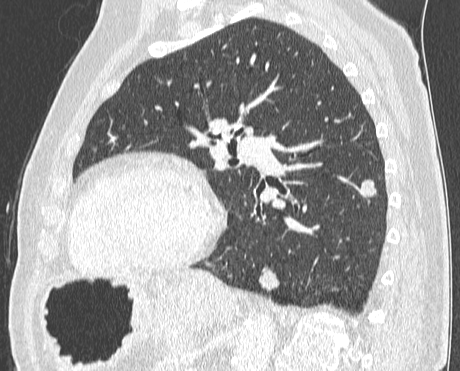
Chest CT, sagittal reconstruction, lung window (level -600, width 1600 HU).
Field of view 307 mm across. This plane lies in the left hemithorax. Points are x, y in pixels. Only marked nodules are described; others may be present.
Four nodules are seen on this plane. (1) Pulmonary nodule, 4 mm, in the left lung, anterior, at (95, 149). (2) 7 x 4 mm pulmonary nodule in the left upper lung, at (209, 83). (3) 16 x 15 mm solid pulmonary nodule in the left lower lobe, at (269, 280). (4) Solid pulmonary nodule, 14 x 13 mm, in the left lung, posteriorly, at (368, 189).